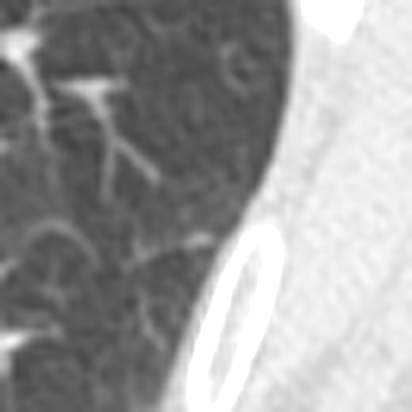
CT of the chest, series of three enlarged axial images, cranial to caudal, lung window (level -600, width 1500 HU).
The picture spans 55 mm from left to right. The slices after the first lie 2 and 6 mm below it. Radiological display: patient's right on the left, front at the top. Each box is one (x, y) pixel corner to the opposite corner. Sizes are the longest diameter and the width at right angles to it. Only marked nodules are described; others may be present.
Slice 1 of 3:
Solid nodule in the lung, about 0.4 x 0.3 cm. It is larger on the slices below. Location on the image: (191, 228) to (214, 246).
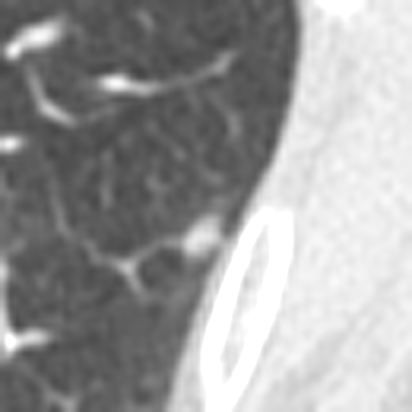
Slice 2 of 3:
About 0.7 x 0.5 cm here. Position: (184, 210) to (227, 259).
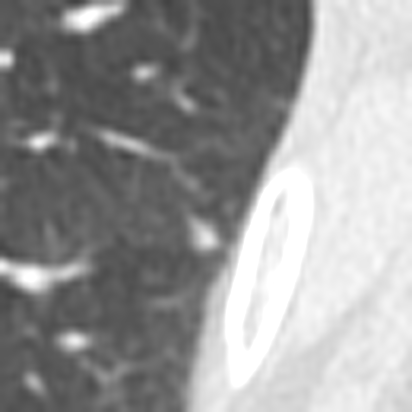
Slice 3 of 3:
At this level it is about 0.5 x 0.3 cm. It is larger on the slices above. Its bounding box is (191, 222) to (218, 253).
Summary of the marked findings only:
Solid nodule in the lung. It measures 0.7 x 0.5 cm on its widest slice and 8 mm from top to bottom, volume about 130 mm³.